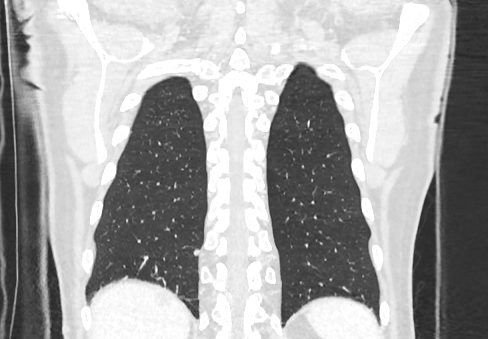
Thoracic CT, coronal reformatted image, lung window (level -550, width 1400 HU).
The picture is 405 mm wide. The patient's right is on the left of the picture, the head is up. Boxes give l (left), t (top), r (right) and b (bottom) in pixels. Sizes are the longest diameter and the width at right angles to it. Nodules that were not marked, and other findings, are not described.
FINDINGS: A solid pulmonary nodule is seen in the right lower lobe; it measures about 7 mm on this plane. It is of uniform soft-tissue density and hides the vessels within it. Location on the image: l=194, t=249, r=200, b=255.
Conclusion: Solid pulmonary nodule in the right lower lobe, 7 mm.